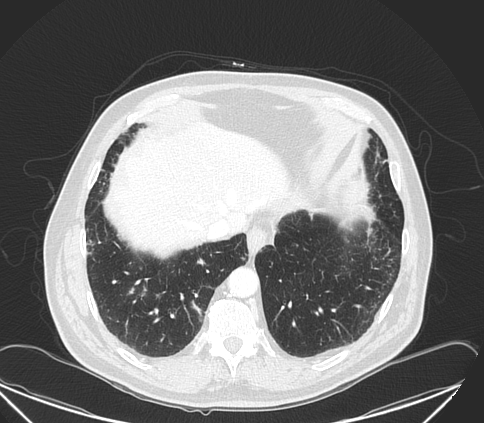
CT of the chest with intravenous contrast, transverse slice, lung window (level -550, width 1400 HU).
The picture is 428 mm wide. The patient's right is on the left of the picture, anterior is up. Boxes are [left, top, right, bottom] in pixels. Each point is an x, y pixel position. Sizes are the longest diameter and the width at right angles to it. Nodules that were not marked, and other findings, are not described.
- Findings: Two nodules are seen on this slice. (1) Nodule, 4 mm, in the right basal zone, away from the chest wall, at (133, 289). (2) Nodule, 7 x 4 mm, in the right basal lung, away from the chest wall, within [198, 259, 204, 265].
- Impression: Two pulmonary nodules in the right lung, the largest 7 mm on this slice.